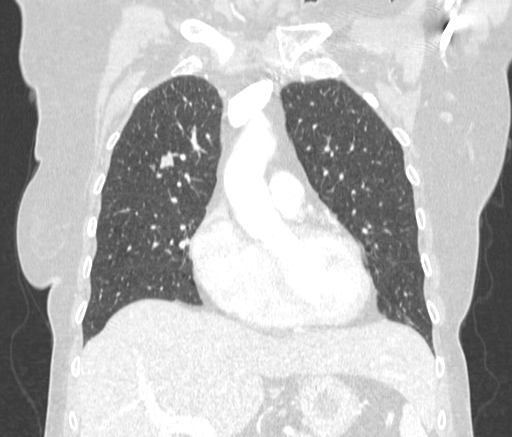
Thoracic CT with intravenous contrast, coronal reconstruction, lung window settings.
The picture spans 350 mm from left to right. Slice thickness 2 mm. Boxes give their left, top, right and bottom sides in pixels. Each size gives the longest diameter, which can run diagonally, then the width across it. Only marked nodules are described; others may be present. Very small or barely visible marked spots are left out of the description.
This plane shows a solid nodule of about 14 by 10 mm in the right lung. It is of uniform soft-tissue density and hides the vessels within it. Its bounding box is left=161, top=151, right=174, bottom=169.